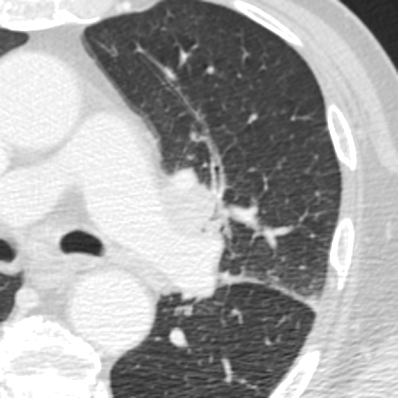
Chest CT, seven magnified axial slices from top to bottom, lung window (level -500, width 1500 HU).
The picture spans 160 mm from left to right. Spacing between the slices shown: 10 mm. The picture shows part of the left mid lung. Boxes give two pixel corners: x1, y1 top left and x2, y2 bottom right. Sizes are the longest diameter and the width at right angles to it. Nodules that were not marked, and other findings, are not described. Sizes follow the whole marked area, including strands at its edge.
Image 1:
Solid lung nodule in the left mid lung, about 2.9 x 2.0 cm. Its bounding box is x1=163 y1=184 x2=220 y2=238.
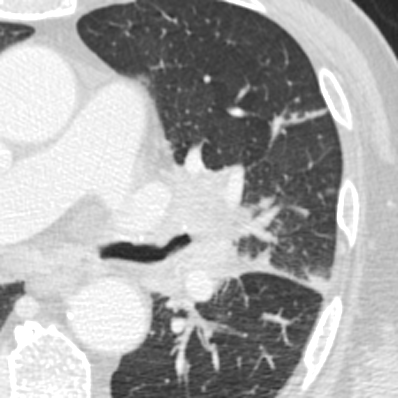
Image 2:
Solid lung mass in the left mid zone, about 5.6 x 5.3 cm. Location on the image: x1=144 y1=168 x2=268 y2=291.
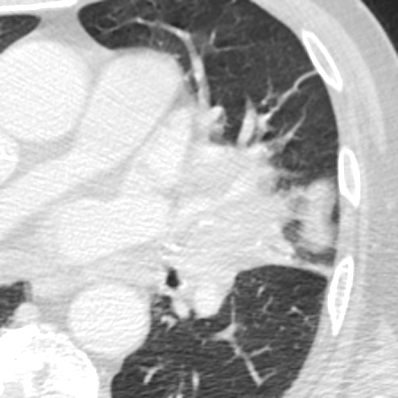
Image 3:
An irregularly shaped solid lung mass is seen in the left mid lung; it measures about 10.4 x 5.8 cm on this slice. Position: x1=89 y1=147 x2=335 y2=301.
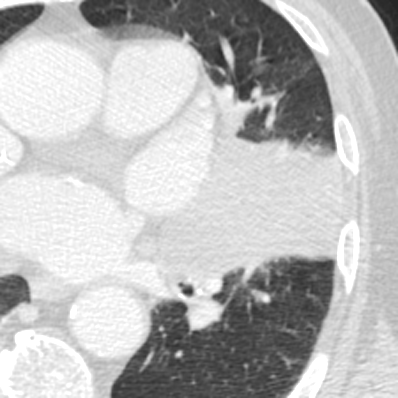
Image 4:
This slice shows a solid lung mass of about 8.8 x 6.8 cm in the mid zone of the left lung. It is dense throughout, with no ground-glass part. Its bounding box is x1=142 y1=115 x2=339 y2=280.
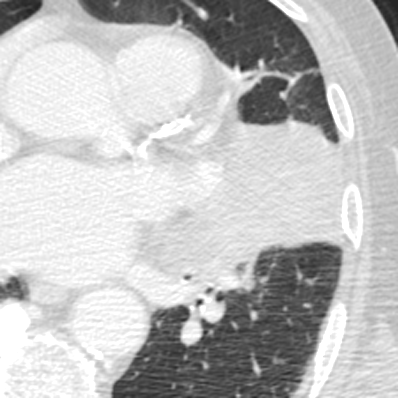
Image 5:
There is an irregularly shaped solid lung mass in the left mid lung, measuring about 8.7 x 5.8 cm. Position: x1=154 y1=124 x2=344 y2=284.
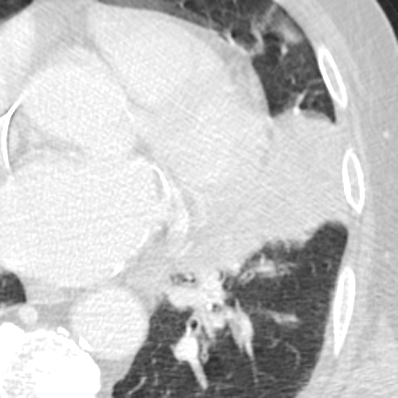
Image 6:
A solid lung mass is seen in the left mid zone; it measures about 8.6 x 5.0 cm on this slice. Position: x1=179 y1=115 x2=351 y2=280.
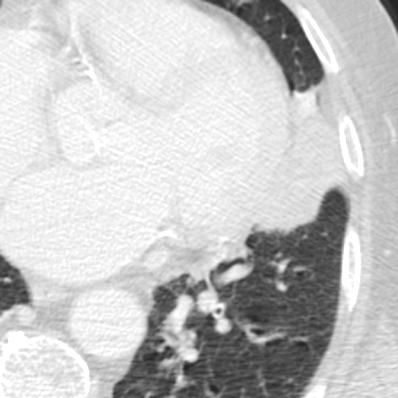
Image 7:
A solid lung mass is seen in the left mid lung; it measures about 5.6 x 3.4 cm on this slice. Position: x1=258 y1=97 x2=349 y2=232.
IMPRESSION: Solid lung mass in the left mid zone, up to 10.4 cm on these images.